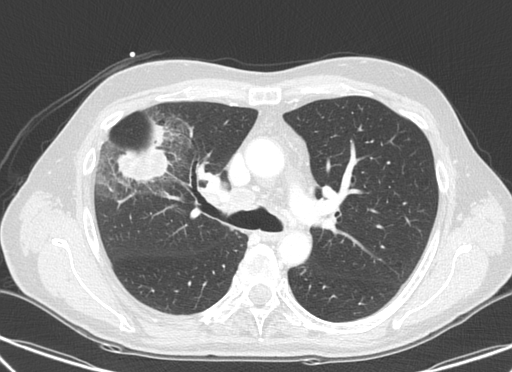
CT of the chest, axial slice, lung window (level -600, width 1500 HU).
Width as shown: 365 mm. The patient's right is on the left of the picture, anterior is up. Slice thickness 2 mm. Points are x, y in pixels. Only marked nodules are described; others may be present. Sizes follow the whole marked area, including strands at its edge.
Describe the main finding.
This slice shows a solid lung mass of about 44 by 32 mm in the right upper lobe, anteriorly.
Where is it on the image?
It lies at (153, 163).